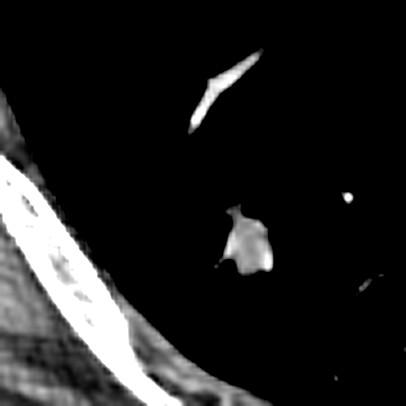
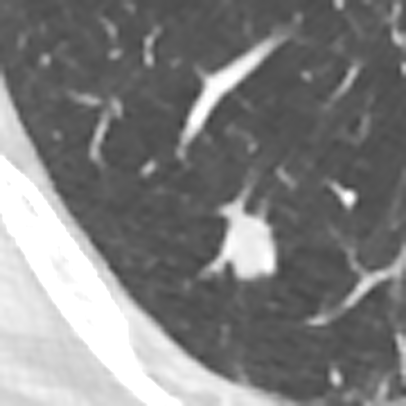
Thoracic CT, enlarged axial slice, shown in a soft-tissue window and a lung window.
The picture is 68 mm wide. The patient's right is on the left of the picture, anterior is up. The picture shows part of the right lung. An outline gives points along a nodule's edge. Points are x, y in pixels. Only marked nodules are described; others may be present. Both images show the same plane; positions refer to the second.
FINDINGS: This slice shows a solid nodule of about 1.4 x 1.0 cm in the right lung. Outline: (231, 204) (222, 260) (236, 278) (273, 278) (279, 270) (273, 226).
Impression: Right lung: solid nodule, 1.4 cm.